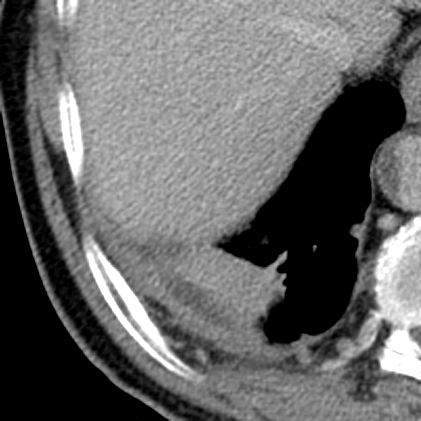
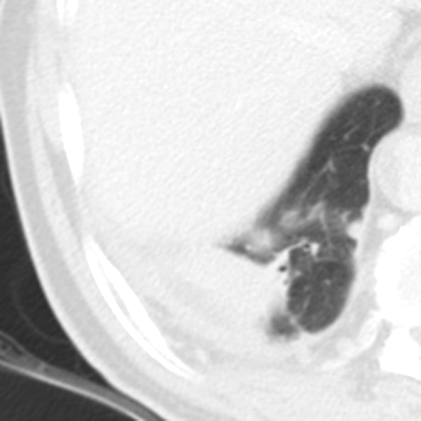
Thoracic CT, axial slice, magnified, mediastinal window, then lung window.
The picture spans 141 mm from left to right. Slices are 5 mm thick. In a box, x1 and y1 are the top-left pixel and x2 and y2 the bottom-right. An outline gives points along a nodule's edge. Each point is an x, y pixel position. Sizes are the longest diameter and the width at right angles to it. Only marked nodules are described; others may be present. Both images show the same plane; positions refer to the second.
This slice shows at least two lesions. (1) 6.0 x 3.6 cm lesion, within x1=119 y1=249 x2=288 y2=347. (2) 1.3 x 0.6 cm irregular nodule or cluster of touching nodules, outline 366,205 361,207 360,216 354,218 346,228 348,235 355,242 359,240 359,232 368,207.